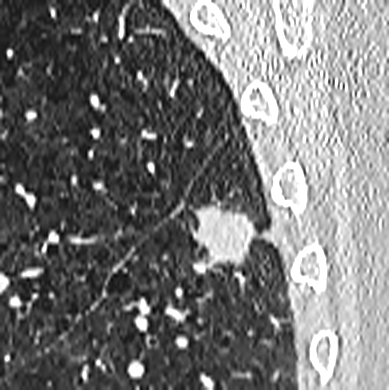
CT of the lungs, enlarged sagittal reconstruction, lung window.
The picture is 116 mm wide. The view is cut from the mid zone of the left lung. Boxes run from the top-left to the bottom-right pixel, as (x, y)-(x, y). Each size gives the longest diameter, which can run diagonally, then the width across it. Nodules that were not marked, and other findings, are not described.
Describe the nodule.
There is a solid nodule in the left mid zone, measuring about 21 by 18 mm.
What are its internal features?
It is of uniform soft-tissue density and hides the vessels within it.
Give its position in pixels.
Position: (197, 205)-(259, 263).